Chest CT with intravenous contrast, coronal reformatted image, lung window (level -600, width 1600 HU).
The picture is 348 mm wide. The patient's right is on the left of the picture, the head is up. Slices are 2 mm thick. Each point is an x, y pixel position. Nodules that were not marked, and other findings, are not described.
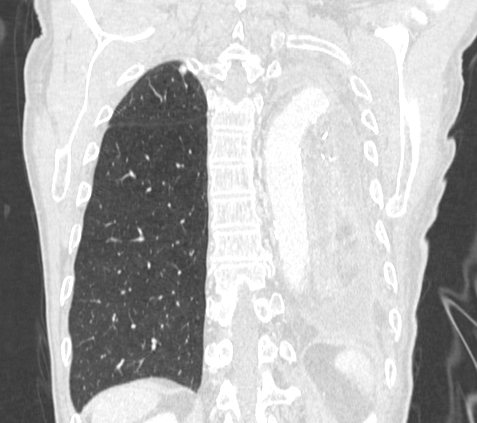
On this image: There is a solid nodule in the right lung, measuring about 7 mm. It is of uniform soft-tissue density and hides the vessels within it. Location on the image: (183, 69).
Conclusion: 7 mm solid nodule in the right lung.